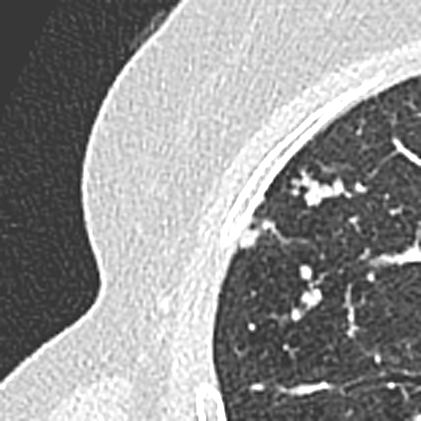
Thoracic CT, magnified transverse slice, lung window (level -600, width 1500 HU).
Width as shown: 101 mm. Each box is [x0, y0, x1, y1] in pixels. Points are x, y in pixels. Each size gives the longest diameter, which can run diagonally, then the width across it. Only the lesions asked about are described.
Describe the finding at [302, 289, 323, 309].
Nodule in the lung, surrounded by aerated lung, about 0.6 x 0.5 cm.
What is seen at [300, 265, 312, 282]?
Nodule, about 0.4 x 0.3 cm.
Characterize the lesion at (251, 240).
Irregular nodule or cluster of touching nodules, about 0.9 x 0.4 cm.